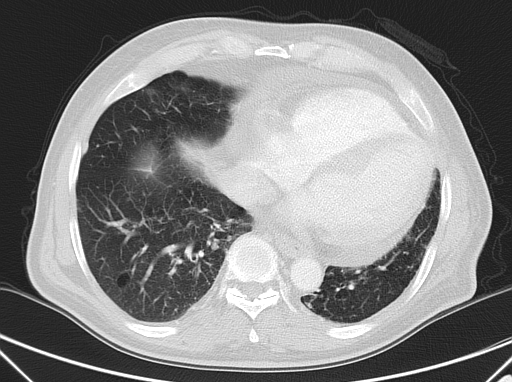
Chest CT, series of seven axial images, cranial to caudal, lung window settings.
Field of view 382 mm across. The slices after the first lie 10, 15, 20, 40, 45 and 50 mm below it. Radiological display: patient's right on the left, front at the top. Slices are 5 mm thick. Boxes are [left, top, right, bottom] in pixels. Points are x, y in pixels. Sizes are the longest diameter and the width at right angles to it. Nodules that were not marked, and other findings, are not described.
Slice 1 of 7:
Two nodules are seen on this slice. (1) 6 mm nodule in the right lung, within [211, 243, 219, 250]. (2) 6 by 4 mm nodule in the right lung, at (230, 238).
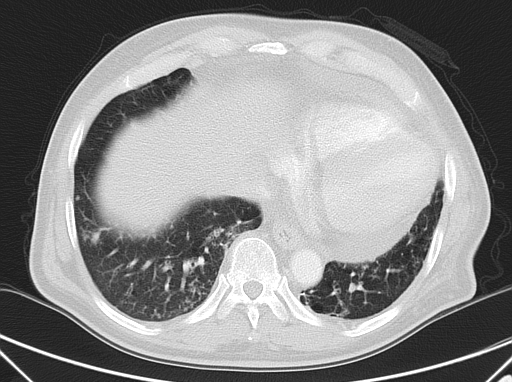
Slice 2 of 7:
There are two pulmonary nodules on this slice. (1) Nodule, 6 by 4 mm, in the right lung, against the costal pleura, at (78, 197). (2) 8 by 6 mm nodule in the basal zone of the left lung, posteriorly, away from the chest wall, within [349, 283, 356, 292].
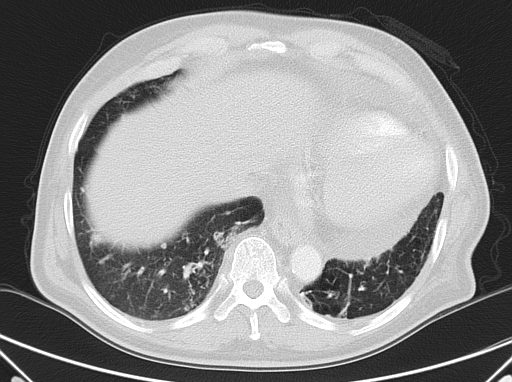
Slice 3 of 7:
A nodule is seen in the right lung; it measures about 5 mm on this slice. Location on the image: (164, 246).
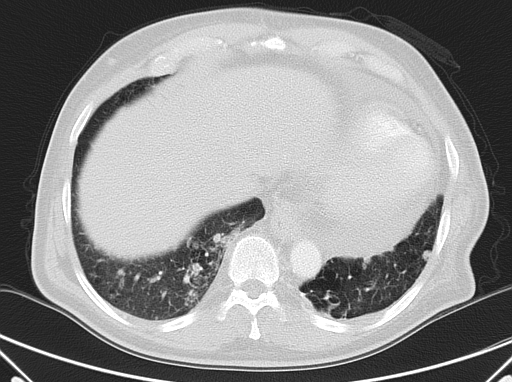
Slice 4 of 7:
This slice shows at least five nodules. (1) 5 mm nodule in the right lung, posterior, at (121, 272). (2) 7 mm nodule in the right lung, posterior, surrounded by aerated lung, within [192, 263, 200, 271]. (3) 7 mm nodule in the right lung, within [213, 234, 220, 243]. (4) 6 mm irregular nodule or cluster of touching nodules in the basal zone of the left lung, within [363, 256, 370, 268]. (5) Nodule, 9 by 5 mm, in the left basal zone, against the costal pleura, within [422, 250, 430, 260].
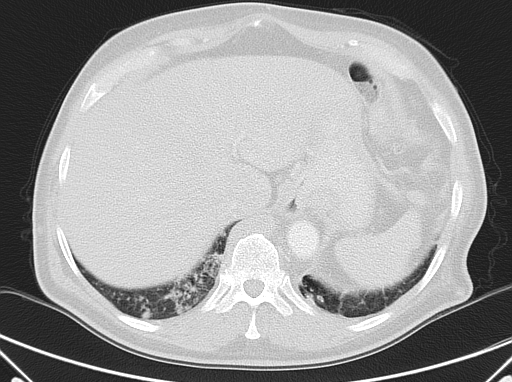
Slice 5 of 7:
Six nodules are seen on this slice. (1) Nodule, 9 by 6 mm, in the right lung, in contact with the chest wall pleura, within [141, 311, 151, 319]. (2) 13 by 7 mm nodule in the right lung, within [176, 305, 191, 314]. (3) Nodule, 5 mm, in the right lung, at (195, 300). (4) Nodule, 5 mm, in the right lung, within [219, 232, 225, 238]. (5) 6 mm nodule in the left basal lung, within [307, 293, 313, 299]. (6) Nodule, 6 mm, in the left basal lung, close to the pleura, within [317, 295, 324, 301].
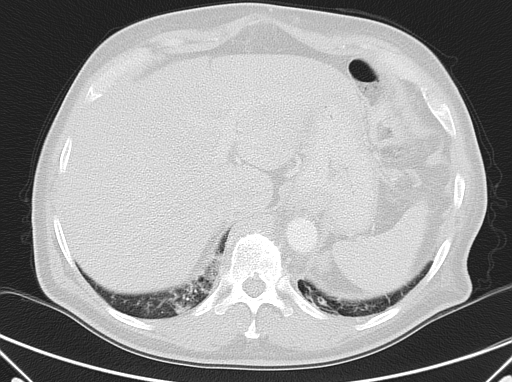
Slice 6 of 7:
This slice shows a nodule of about 11 by 7 mm in the right lung. Location on the image: [175, 306, 188, 314].
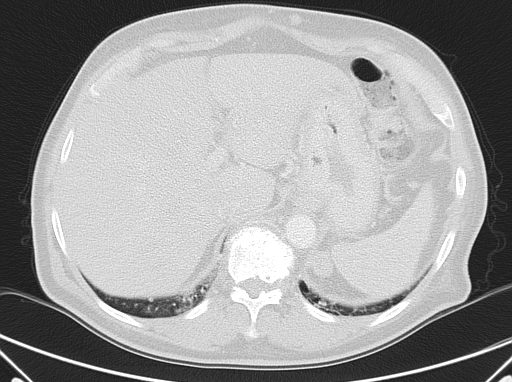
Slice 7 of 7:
There is a nodule in the right lung, measuring about 4 mm. It lies at (151, 300).
Summary: These slices show multiple nodules in both lungs.